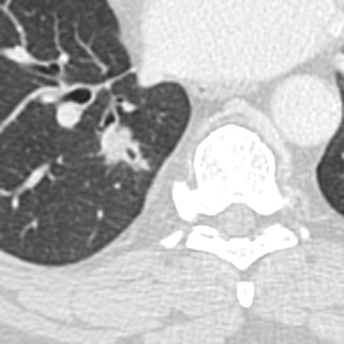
CT of the lungs, six enlarged axial slices from top to bottom, lung window.
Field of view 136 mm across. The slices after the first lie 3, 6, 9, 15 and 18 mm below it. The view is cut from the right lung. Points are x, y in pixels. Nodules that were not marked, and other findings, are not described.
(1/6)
A solid nodule is seen in the right lung; it measures about 2.3 x 1.6 cm on this slice.
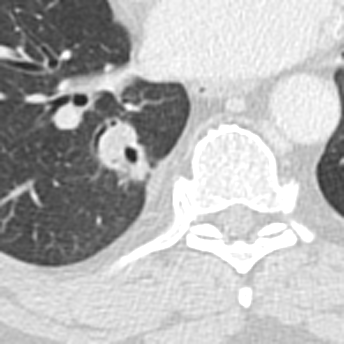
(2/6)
At this level it is about 2.6 x 2.1 cm.
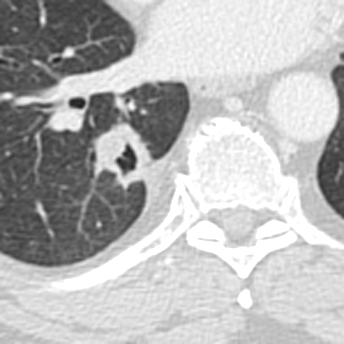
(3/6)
At this level it is about 2.6 x 2.3 cm.
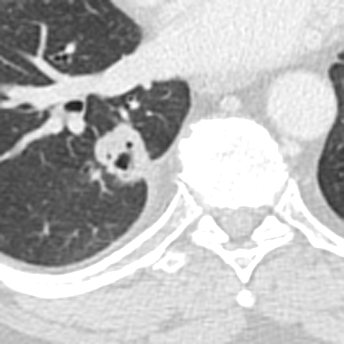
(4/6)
It measures about 2.6 x 2.2 cm on this slice.
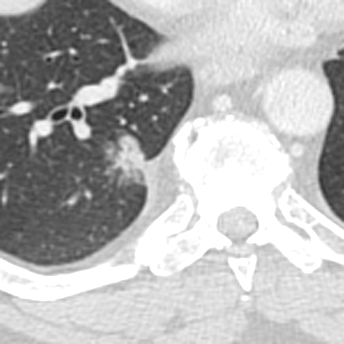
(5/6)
About 2.3 x 2.0 cm here.
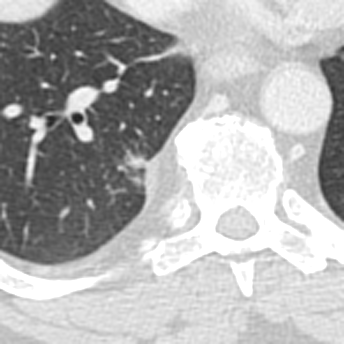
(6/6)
It measures about 0.9 x 0.8 cm on this slice. This slice passes near its lower edge. It lies at (134, 163).
Summary: Solid nodule in the right lung. It has a volume of about 6.1 mL and a craniocaudal extent of 23 mm.